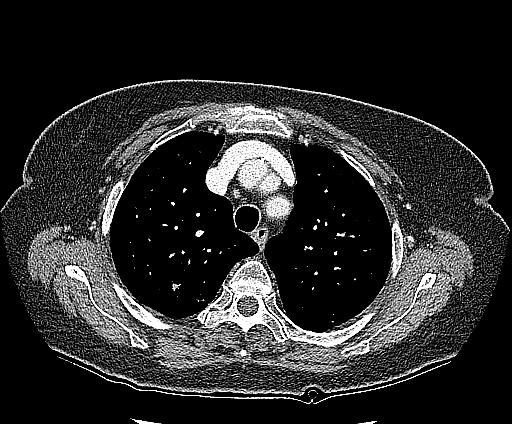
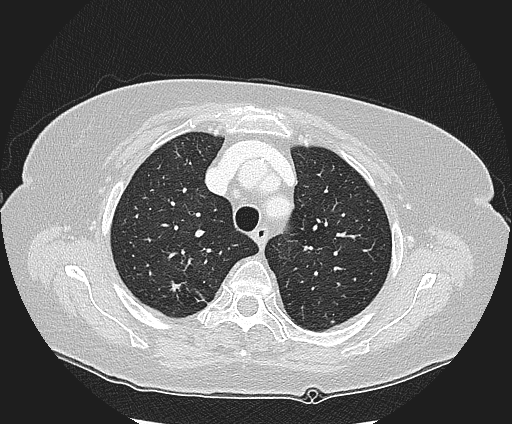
CT of the lungs, axial slice, mediastinal window, then lung window.
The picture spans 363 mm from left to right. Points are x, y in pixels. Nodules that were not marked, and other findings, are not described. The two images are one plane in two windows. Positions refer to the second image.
Findings: Solid lung nodule in the right upper zone, posteriorly, surrounded by aerated lung, about 0.9 x 0.6 cm. Location on the image: (175, 286).
Conclusion: Solid lung nodule in the right upper lung, 0.9 cm.